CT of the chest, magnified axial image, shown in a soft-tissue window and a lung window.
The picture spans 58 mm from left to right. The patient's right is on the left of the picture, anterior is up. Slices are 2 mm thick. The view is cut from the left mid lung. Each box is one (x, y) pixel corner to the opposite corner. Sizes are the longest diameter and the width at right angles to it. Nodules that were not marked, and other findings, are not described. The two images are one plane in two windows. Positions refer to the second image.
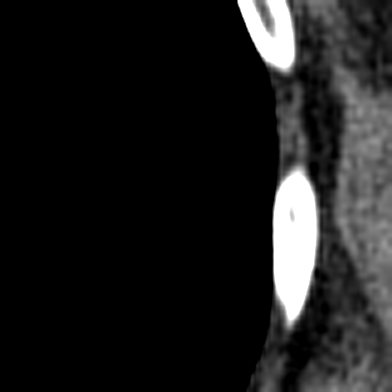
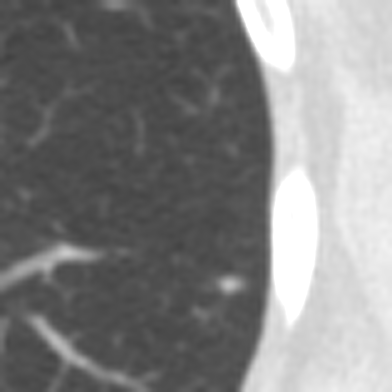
- Findings: Lung nodule in the mid zone of the left lung, peripheral, about 5 by 3 mm.
- Appearance: It lies about 3 mm from the chest wall pleura.
- Position: (218, 278) to (247, 300).
- Impression: Lung nodule in the mid zone of the left lung, 4 mm in average diameter.